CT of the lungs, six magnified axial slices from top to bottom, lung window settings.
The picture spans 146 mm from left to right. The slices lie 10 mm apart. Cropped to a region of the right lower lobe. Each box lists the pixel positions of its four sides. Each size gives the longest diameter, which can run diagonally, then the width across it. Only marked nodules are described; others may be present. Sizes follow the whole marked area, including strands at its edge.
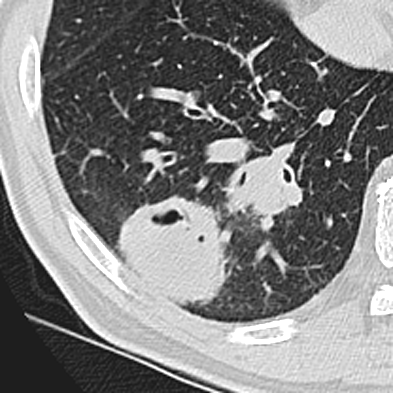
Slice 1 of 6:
Solid mass in the right lower lobe, against the costal pleura, about 4.4 x 3.8 cm in its largest part. On this slice it appears as two separate parts. Its bounding box is left=119, top=197, right=231, bottom=307.
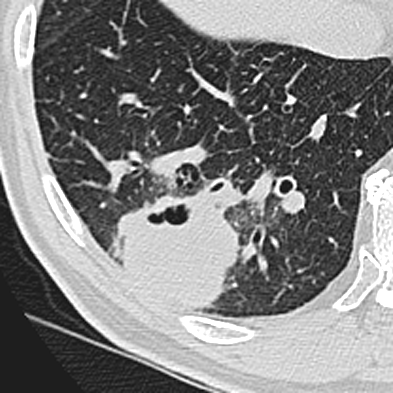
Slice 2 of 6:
This slice shows a solid mass of about 6.9 x 4.6 cm in the right lower lobe, in contact with the chest wall pleura. Position: left=113, top=170, right=273, bottom=311.
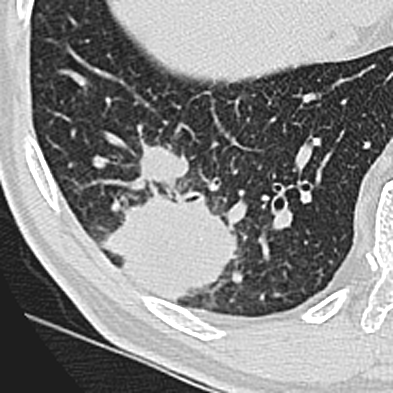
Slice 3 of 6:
There is an irregularly shaped solid mass in the right lower lobe, abutting the pleura, measuring about 5.9 x 5.6 cm. Its bounding box is left=102, top=146, right=247, bottom=301.
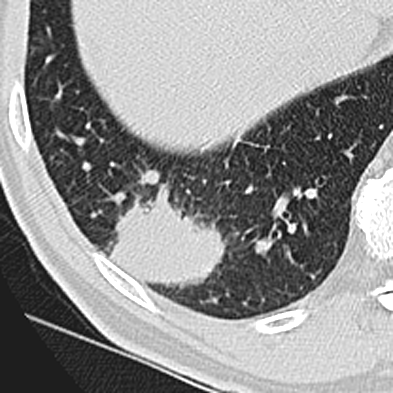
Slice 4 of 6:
This slice shows a solid mass of about 4.7 x 4.2 cm in the right lower lobe. Location on the image: left=110, top=172, right=224, bottom=288.
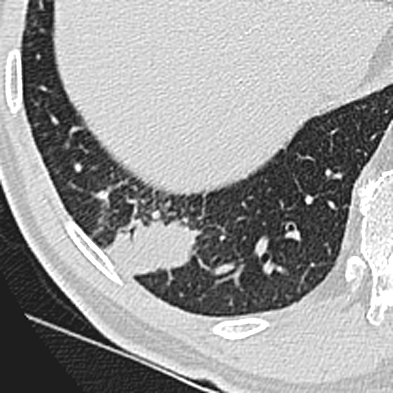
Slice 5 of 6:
There is a solid mass in the right lower lobe, measuring about 3.7 x 2.3 cm. It is larger on the slices above. Position: left=105, top=210, right=201, bottom=275.
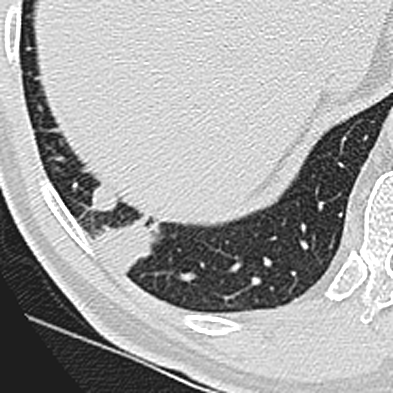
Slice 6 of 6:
There are two pulmonary nodules on this slice. (1) Solid nodule, 1.0 x 1.0 cm, in the right lung, within left=93, top=189, right=118, bottom=214. (2) 2.5 x 2.1 cm solid mass in the right lower lobe, within left=93, top=215, right=160, bottom=275.
Impression: These slices show two lesions in the right lung.